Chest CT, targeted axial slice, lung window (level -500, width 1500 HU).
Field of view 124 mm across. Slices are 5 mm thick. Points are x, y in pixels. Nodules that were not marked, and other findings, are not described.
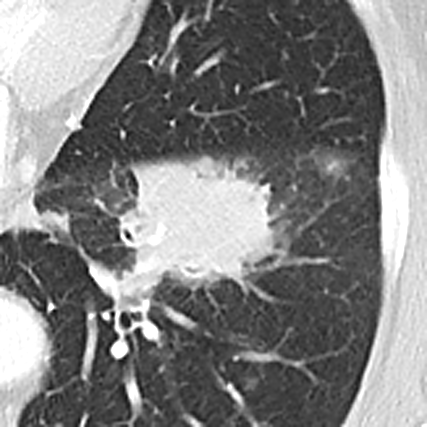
Description: There are two pulmonary lesions on this slice. (1) 52 by 45 mm solid mass, at (200, 222). (2) Nodule, 11 by 9 mm, peripheral, at (335, 165).
Impression: Multiple pulmonary lesions, up to 52 mm here.